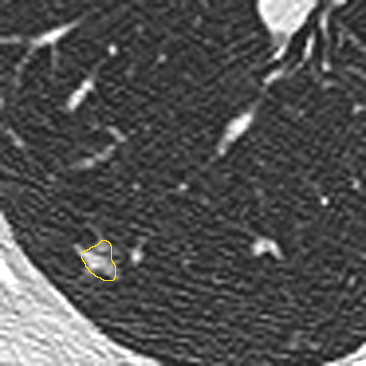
CT of the lungs, transverse slice, magnified, lung window settings.
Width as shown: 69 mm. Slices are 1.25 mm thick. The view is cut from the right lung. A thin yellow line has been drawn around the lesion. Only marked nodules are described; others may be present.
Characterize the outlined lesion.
A nodule is seen in the right lung; it measures about 7 mm on this slice.